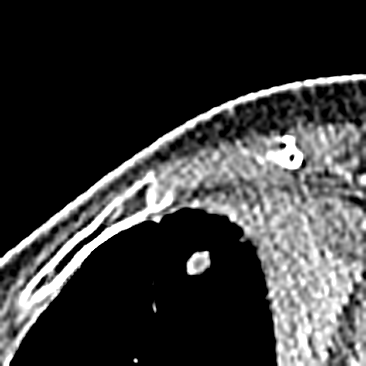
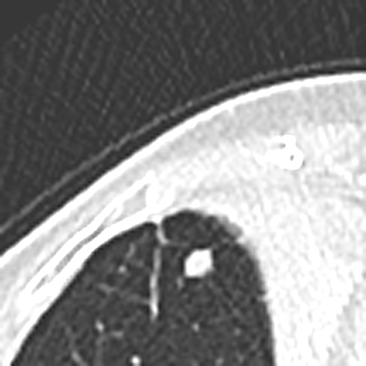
Thoracic CT, transverse slice, magnified, shown in a soft-tissue window and a lung window.
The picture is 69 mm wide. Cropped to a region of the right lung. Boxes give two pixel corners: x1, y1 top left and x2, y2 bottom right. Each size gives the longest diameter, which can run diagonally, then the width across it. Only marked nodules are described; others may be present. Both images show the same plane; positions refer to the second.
On this image: A solid nodule is seen in the right lung, close to the pleura; it measures about 0.6 x 0.6 cm on this slice. It lies about 6 mm from the chest wall pleura. Position: x1=185 y1=250 x2=214 y2=279.
Summary: Solid nodule in the right lung, mean diameter 0.6 cm.